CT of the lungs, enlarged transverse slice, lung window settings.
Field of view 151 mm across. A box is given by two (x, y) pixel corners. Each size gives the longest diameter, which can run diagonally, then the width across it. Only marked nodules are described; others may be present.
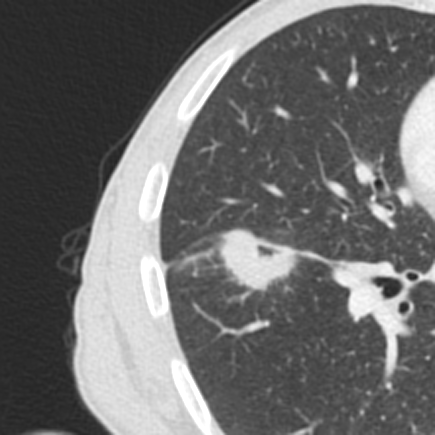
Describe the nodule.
Solid mass in the lung, about 28 by 19 mm.
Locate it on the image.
Its bounding box is (218, 228)-(296, 292).